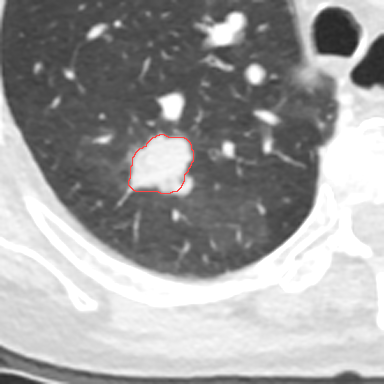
CT of the chest, magnified axial image, lung window (level -550, width 1400 HU).
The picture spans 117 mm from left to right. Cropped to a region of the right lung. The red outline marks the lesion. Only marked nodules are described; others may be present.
Description: Solid nodule in the right lung, away from the chest wall, about 22 by 16 mm.